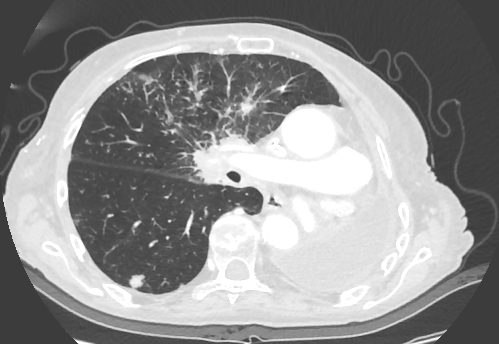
Chest CT, axial image, lung window (level -600, width 1600 HU).
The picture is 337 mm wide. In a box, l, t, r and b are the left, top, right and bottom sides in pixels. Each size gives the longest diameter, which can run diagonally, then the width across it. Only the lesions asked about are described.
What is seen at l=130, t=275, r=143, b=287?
Solid nodule in the right lung, posterior, against the costal pleura, about 11 by 10 mm. It is of uniform soft-tissue density and hides the vessels within it.